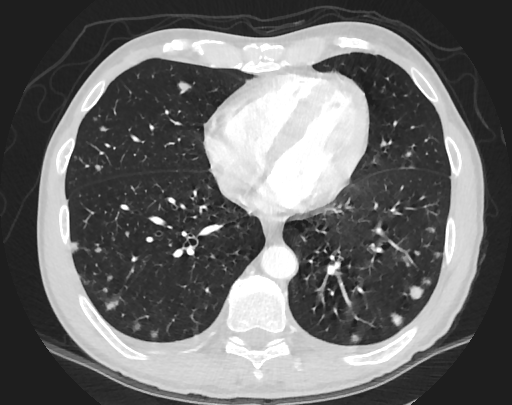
Thoracic CT, contrast-enhanced, axial image, lung window settings.
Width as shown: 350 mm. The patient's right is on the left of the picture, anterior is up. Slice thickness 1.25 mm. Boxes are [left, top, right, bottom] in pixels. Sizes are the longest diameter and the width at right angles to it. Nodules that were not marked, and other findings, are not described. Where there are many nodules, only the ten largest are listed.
Description: Numerous pulmonary nodules are seen on this slice. (1) Nodule, 9 x 7 mm, in the right lower zone, within [71, 242, 78, 254]. (2) 10 x 5 mm nodule in the right lower zone, posteriorly, within [107, 301, 118, 309]. (3) 6 mm nodule in the right lower zone, posteriorly, within [134, 322, 140, 331]. (4) 6 mm nodule in the lower zone of the right lung, posteriorly, subpleural, within [151, 329, 158, 337]. (5) Nodule, 9 x 6 mm, in the lower zone of the right lung, anteriorly, within [179, 82, 191, 90]. (6) Nodule, 7 mm, in the left lower zone, posterior, within [351, 334, 360, 342]. (7) 11 x 9 mm nodule in the lower zone of the left lung, posteriorly, within [391, 313, 404, 327]. (8) Nodule, 11 x 10 mm, in the lower zone of the left lung, posteriorly, subpleural, within [410, 285, 423, 299]. (9) Nodule, 7 x 4 mm, in the lower zone of the left lung, within [427, 227, 435, 233]. (10) Nodule, 5 mm, in the left lower zone, abutting the pleura, within [434, 252, 440, 258].
Impression: Multiple pulmonary nodules in both lungs, up to 11 mm here.